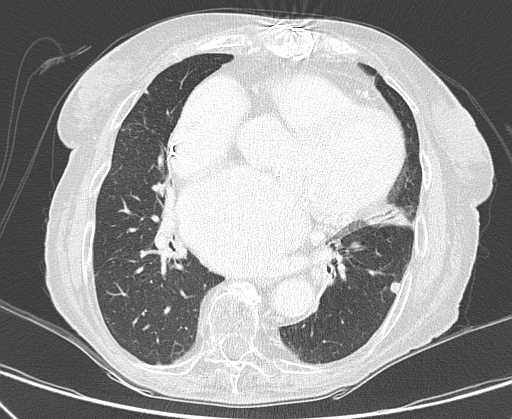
Chest CT with intravenous contrast, axial image, lung window settings.
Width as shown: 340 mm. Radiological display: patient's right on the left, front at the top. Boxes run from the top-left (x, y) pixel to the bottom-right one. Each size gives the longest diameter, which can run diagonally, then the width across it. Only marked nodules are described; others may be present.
- Findings: There is an oval solid nodule in the left lung, posterior, against the costal pleura, measuring about 9 x 6 mm.
- Appearance: It is dense throughout, with no ground-glass part.
- Position: Its bounding box is (390, 282) to (400, 294).
- Impression: Left lung: solid nodule, 9 mm.